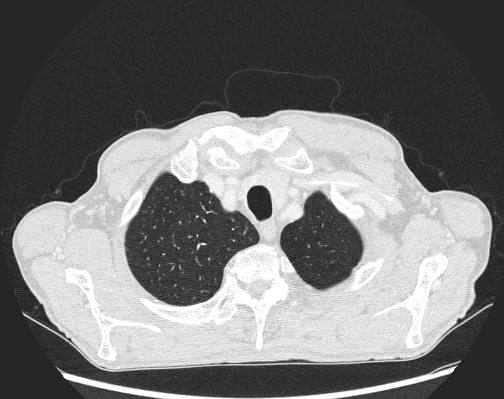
CT of the lungs with intravenous contrast, series of three axial images, cranial to caudal, lung window settings.
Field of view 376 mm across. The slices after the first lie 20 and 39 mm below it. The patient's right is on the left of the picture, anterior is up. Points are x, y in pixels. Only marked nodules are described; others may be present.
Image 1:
No marked nodule on this slice.
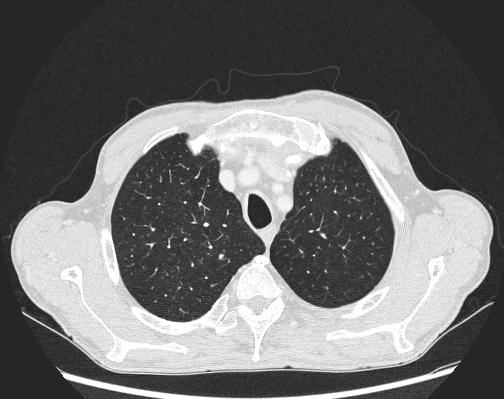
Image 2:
Nodule in the right lung, away from the chest wall, about 0.5 x 0.4 cm. Position: (221, 256).
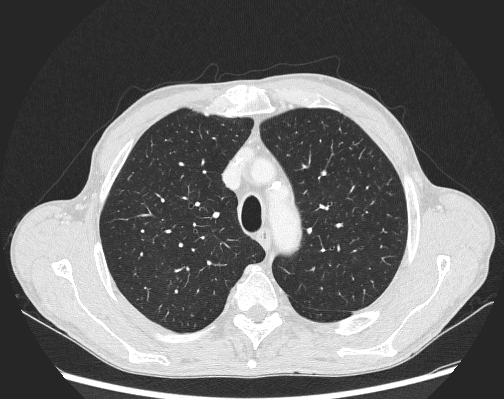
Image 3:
No marked nodule on this slice.
Impression: Nodule in the right lung. It has a volume of about 44 mm³ and a craniocaudal extent of 4 mm.